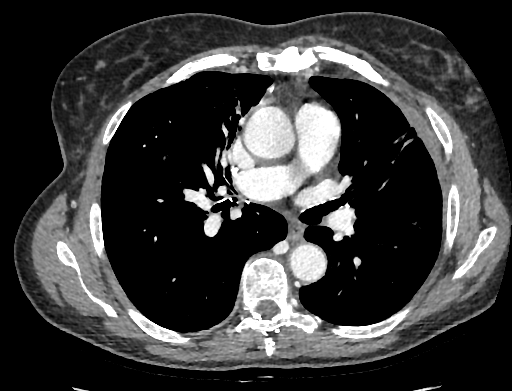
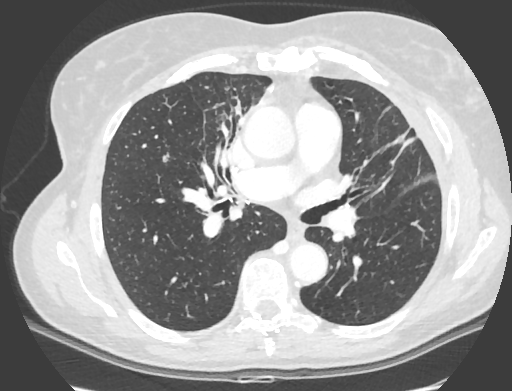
Thoracic CT, transverse slice, mediastinal window, then lung window.
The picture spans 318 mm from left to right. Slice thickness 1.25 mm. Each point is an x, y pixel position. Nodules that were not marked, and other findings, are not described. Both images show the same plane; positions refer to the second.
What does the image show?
Nodule in the mid zone of the right lung, surrounded by aerated lung, about 6 x 4 mm.
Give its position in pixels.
Location on the image: (166, 158).